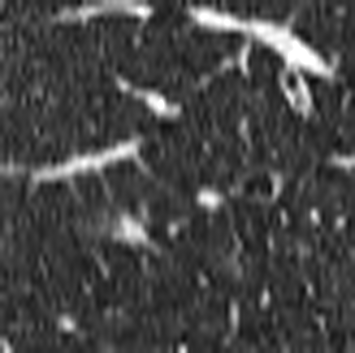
Chest CT, targeted coronal reconstruction, lung window (level -450, width 1500 HU).
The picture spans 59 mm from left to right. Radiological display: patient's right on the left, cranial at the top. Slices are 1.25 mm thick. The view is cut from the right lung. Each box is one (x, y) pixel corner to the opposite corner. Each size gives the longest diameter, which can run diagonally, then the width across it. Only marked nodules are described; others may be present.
Description: There is a part-solid pulmonary nodule in the right lung, measuring about 1.0 x 0.6 cm. It has both a ground-glass part and a denser solid part. It lies within (109, 210) to (160, 252).